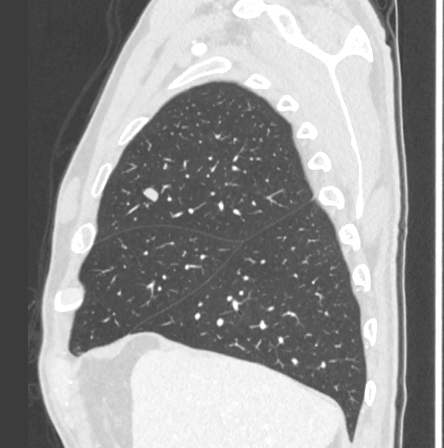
Thoracic CT with intravenous contrast, sagittal reformat, lung window.
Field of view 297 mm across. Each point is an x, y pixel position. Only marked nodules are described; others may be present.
FINDINGS: A solid nodule is seen in the mid zone, anterior; it measures about 1.2 x 0.8 cm on this plane. It is dense throughout, with no ground-glass part. It lies at (150, 192).
Conclusion: 1.2 cm solid nodule in the mid zone.